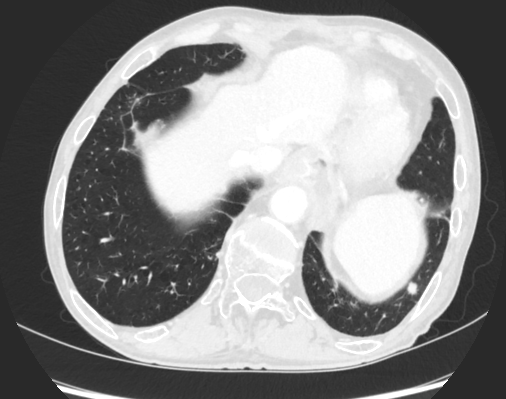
CT of the chest, contrast-enhanced, whole-chest slice followed by magnified views.
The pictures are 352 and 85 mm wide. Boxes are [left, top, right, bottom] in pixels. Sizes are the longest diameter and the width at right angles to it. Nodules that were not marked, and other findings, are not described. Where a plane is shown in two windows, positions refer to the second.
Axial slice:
A solid lung nodule is seen in the left lung, posterior; it measures about 10 x 8 mm on this slice. Its bounding box is [407, 283, 418, 294].
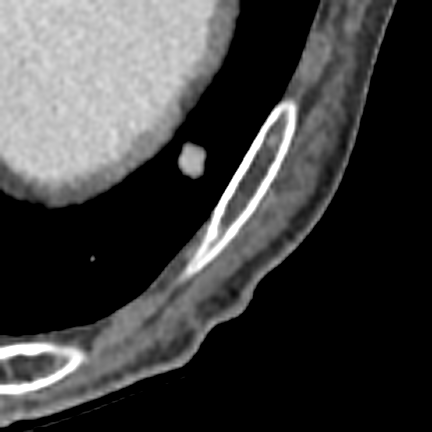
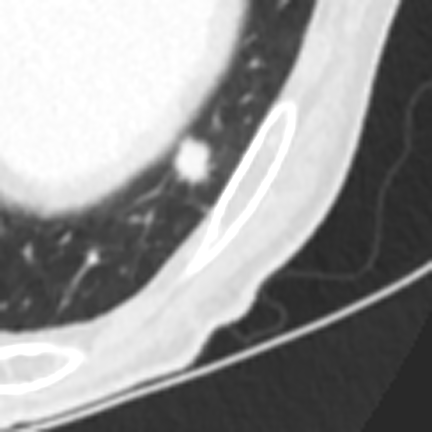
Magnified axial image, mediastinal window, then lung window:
There is a solid lung nodule in the left lung, measuring about 10 x 8 mm. Location on the image: [174, 142, 213, 183].
IMPRESSION: Solid lung nodule in the left lung, up to 10 mm on these images.